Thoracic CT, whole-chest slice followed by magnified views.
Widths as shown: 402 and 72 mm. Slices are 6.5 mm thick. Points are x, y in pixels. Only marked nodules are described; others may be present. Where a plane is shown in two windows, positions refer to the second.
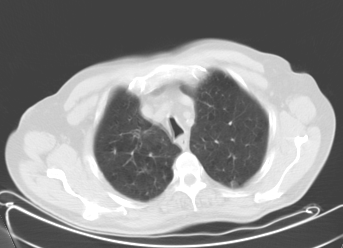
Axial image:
Nodule in the upper zone of the left lung, posterior, in contact with the chest wall pleura, about 10 x 8 mm. Position: (234, 184).
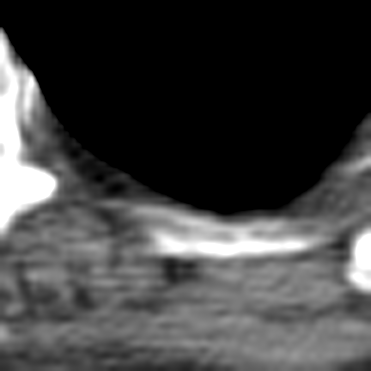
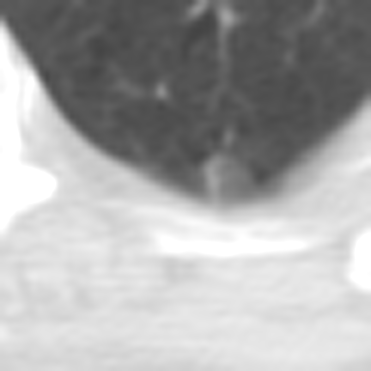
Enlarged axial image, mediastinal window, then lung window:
A nodule is seen in the left upper zone, in contact with the chest wall pleura; it measures about 10 x 8 mm on this slice.
Summary: Nodule in the left upper zone, up to 10 mm on these images.